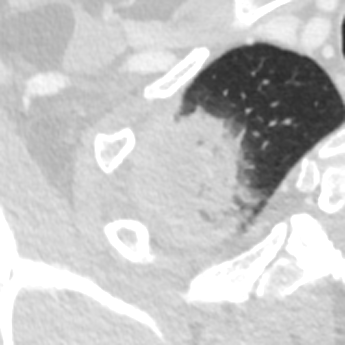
Chest CT, axial slice, magnified, lung window settings.
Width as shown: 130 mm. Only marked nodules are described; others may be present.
This slice shows a solid mass of about 6.0 x 4.7 cm in the lung.